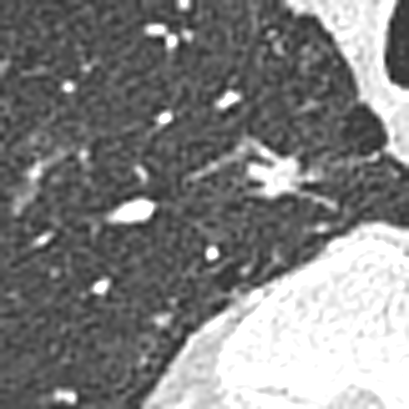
Thoracic CT, enlarged axial slice, lung window.
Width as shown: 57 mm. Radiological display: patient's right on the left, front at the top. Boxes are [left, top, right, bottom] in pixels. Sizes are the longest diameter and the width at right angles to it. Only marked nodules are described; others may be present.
{"findings": "A solid nodule is seen in the lung, away from the chest wall; it measures about 0.7 x 0.6 cm on this slice.", "appearance": "It is dense throughout, with no ground-glass part.", "position": "[253, 158, 302, 201].", "impression": "Solid nodule in the lung, mean diameter 0.6 cm."}